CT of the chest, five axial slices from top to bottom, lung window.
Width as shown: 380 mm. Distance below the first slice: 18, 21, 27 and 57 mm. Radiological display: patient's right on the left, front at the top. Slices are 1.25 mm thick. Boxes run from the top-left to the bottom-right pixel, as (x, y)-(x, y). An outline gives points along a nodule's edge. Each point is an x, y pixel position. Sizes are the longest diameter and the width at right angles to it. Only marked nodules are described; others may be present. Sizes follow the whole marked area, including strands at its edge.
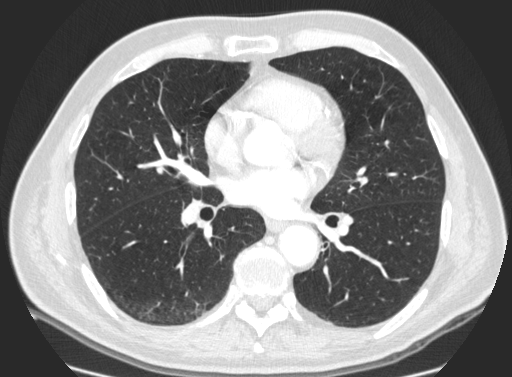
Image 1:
No nodule is recorded at this level.
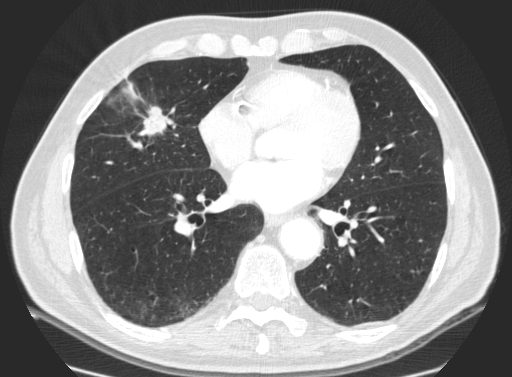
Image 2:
Irregularly shaped solid nodule in the right lung, anteriorly, away from the chest wall, about 2.5 x 1.9 cm. It is dense throughout, with no ground-glass part. Outline: (171, 122) (166, 117) (161, 115) (160, 110) (158, 108) (153, 107) (150, 111) (152, 114) (148, 119) (144, 121) (146, 128) (140, 134) (161, 131) (165, 126) (166, 120) (169, 123).
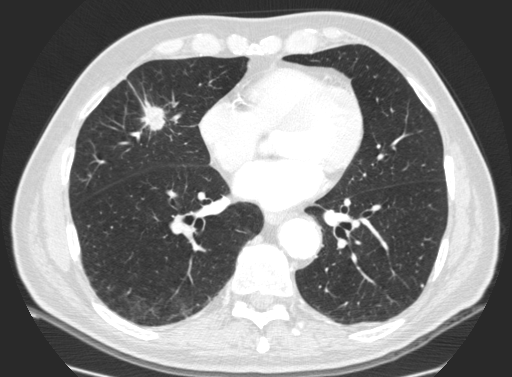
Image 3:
It measures about 1.8 x 1.4 cm on this slice. Its edge follows (149, 107) (145, 111) (145, 118) (152, 129) (161, 128) (163, 126) (163, 117) (161, 111) (157, 109) (155, 106).
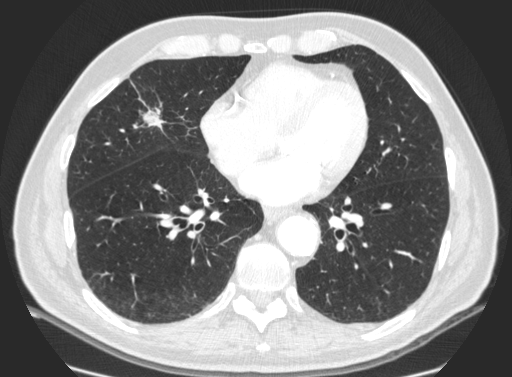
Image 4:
It measures about 1.1 x 1.0 cm on this slice. Location on the image: (145, 111)-(158, 124).
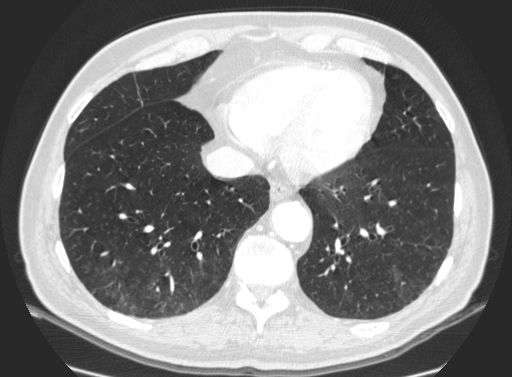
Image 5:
No nodule is marked on this slice.
Summary: Solid nodule in the right lung, up to 2.5 cm on these images.